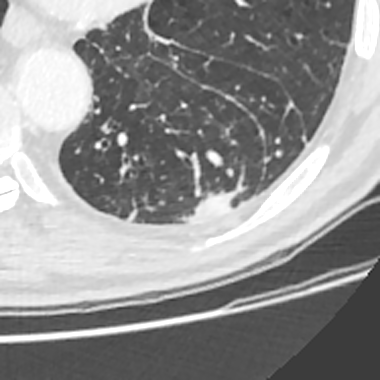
Chest CT, magnified transverse slice, lung window.
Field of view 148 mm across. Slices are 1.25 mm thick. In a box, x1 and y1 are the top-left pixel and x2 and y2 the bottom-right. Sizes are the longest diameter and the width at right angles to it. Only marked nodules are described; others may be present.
Findings: Solid lesion in the lung, against the costal pleura, about 20 by 9 mm. It is dense throughout, with no ground-glass part. Position: x1=191 y1=195 x2=234 y2=225.